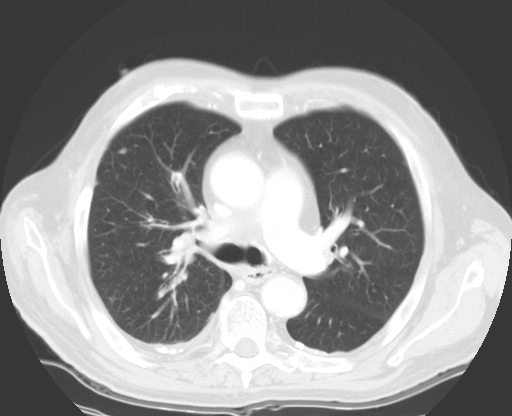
Thoracic CT with intravenous contrast, series of four axial images, cranial to caudal, lung window settings.
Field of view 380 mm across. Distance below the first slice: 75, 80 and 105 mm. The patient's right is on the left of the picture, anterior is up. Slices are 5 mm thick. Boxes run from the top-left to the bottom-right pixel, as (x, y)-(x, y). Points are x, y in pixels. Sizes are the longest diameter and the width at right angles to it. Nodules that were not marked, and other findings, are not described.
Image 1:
Lung nodule in the right lung, anteriorly, close to the pleura, about 6 mm. It lies about 10 mm from the chest wall pleura. It lies within (120, 148)-(127, 155).
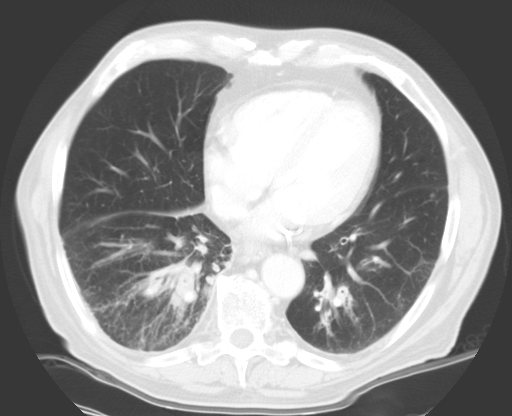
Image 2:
This slice shows a lung nodule of about 4 mm in the left basal lung, close to the pleura. Location on the image: (432, 195).
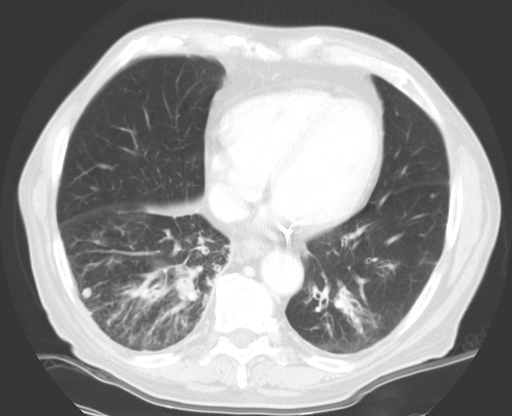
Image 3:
Two nodules are seen on this slice. (1) 10 x 7 mm solid lung nodule in the right basal zone, posterior, within (82, 288)-(91, 299). (2) Lung nodule, 4 mm, in the basal zone of the left lung, at (433, 196).
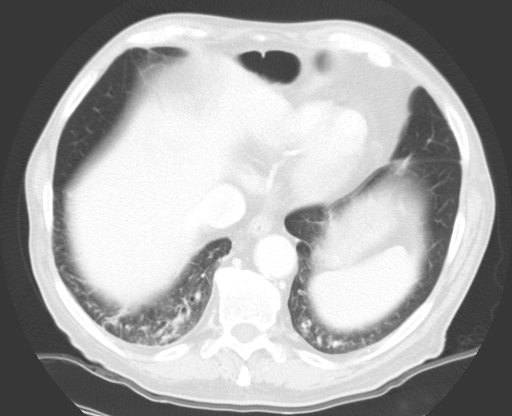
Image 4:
No nodule is recorded at this level.
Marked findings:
These slices show three nodules in both lungs.